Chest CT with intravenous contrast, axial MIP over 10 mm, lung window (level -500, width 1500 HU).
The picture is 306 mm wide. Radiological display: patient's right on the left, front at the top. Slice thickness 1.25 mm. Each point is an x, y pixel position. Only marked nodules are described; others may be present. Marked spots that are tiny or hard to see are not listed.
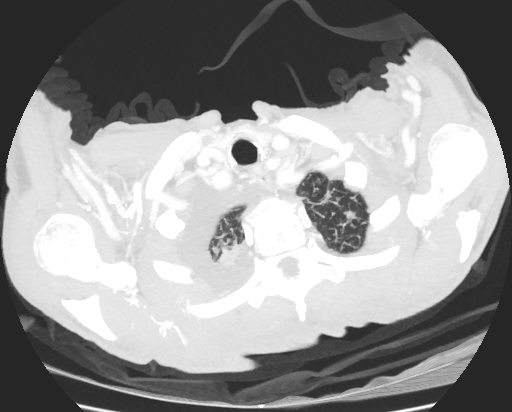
At least two nodules are seen on this projection. (1) Irregular nodule or cluster of touching nodules, 10 by 6 mm, in the left upper lobe, at (329, 195). (2) 12 by 9 mm irregular nodule or cluster of touching nodules in the left upper lobe, at (351, 215).